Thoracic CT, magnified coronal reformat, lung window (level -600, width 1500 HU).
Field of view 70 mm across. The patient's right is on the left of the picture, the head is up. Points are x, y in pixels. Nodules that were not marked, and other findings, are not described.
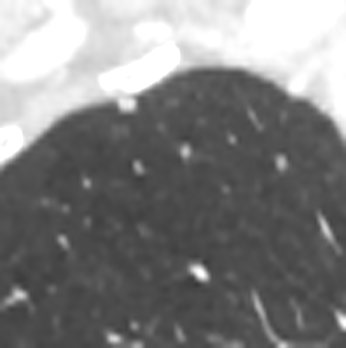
{"findings": "This plane shows a nodule of about 0.3 x 0.3 cm in the lung.", "position": "It lies at (125, 105)."}